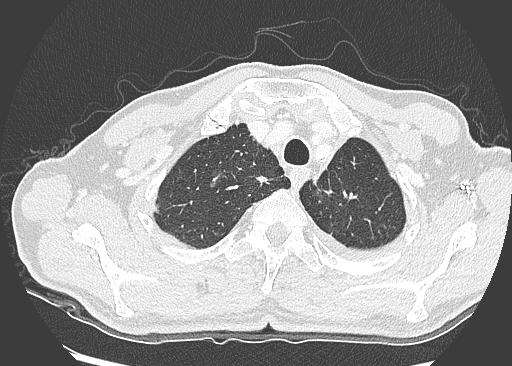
Chest CT with intravenous contrast, axial slice, lung window (level -600, width 1600 HU).
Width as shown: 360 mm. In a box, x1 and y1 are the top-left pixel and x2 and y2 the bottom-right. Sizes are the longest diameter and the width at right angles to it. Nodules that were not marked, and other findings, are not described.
Findings: There is a solid nodule in the lung, surrounded by aerated lung, measuring about 0.8 x 0.5 cm. It is dense throughout, with no ground-glass part. Its bounding box is x1=256 y1=176 x2=267 y2=182.
Impression: Solid nodule in the lung, mean diameter 0.7 cm.